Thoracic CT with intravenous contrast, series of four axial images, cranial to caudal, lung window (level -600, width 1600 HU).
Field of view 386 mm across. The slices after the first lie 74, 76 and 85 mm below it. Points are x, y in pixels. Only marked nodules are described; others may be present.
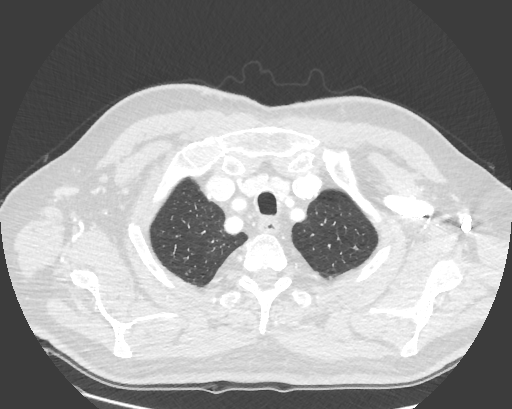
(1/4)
This slice shows a nodule of about 0.3 x 0.2 cm in the upper zone of the right lung, posterior. Location on the image: (186, 273).
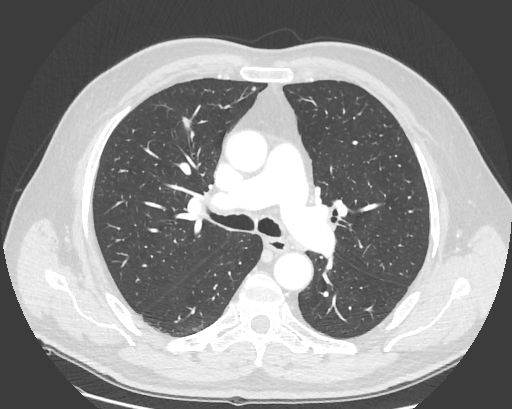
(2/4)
This slice shows two pulmonary nodules. (1) Solid nodule, 0.8 x 0.5 cm, in the right lung, anterior, away from the chest wall, at (187, 123). (2) Solid nodule, 0.4 x 0.4 cm, anterior, at (254, 89).
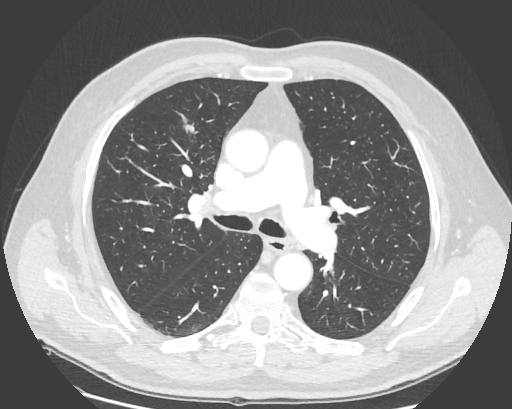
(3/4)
There is a solid nodule in the right lung, anteriorly, measuring about 0.5 x 0.4 cm. It is larger on the slices above. Position: (187, 127).
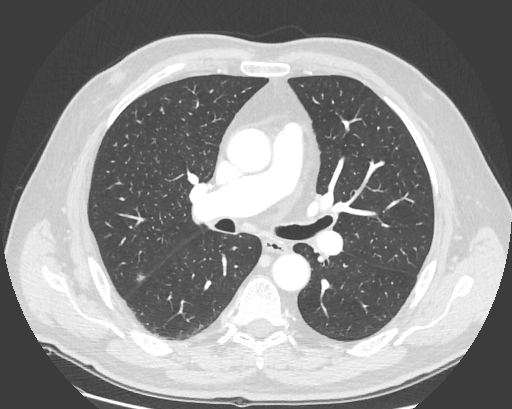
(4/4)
This slice shows a subsolid nodule of about 0.7 x 0.6 cm in the mid zone of the right lung, posteriorly. It lies at (140, 277).
Impression: Multiple pulmonary nodules.